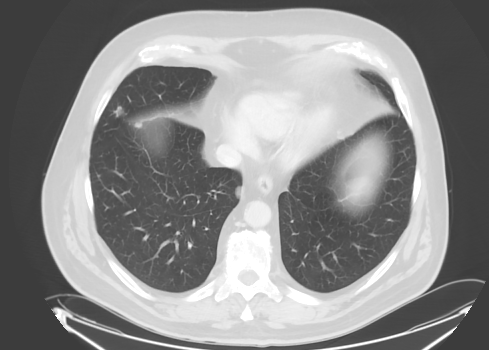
Thoracic CT with intravenous contrast, axial slice, lung window.
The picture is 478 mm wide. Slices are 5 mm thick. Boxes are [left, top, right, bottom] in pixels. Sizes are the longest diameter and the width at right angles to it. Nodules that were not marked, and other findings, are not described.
FINDINGS: Two nodules are seen on this slice. (1) Nodule, 12 by 9 mm, in the right lower lung, anterior, within [114, 106, 124, 116]. (2) 13 by 6 mm solid nodule, within [235, 186, 241, 198].
Conclusion: Multiple pulmonary nodules, up to 13 mm here.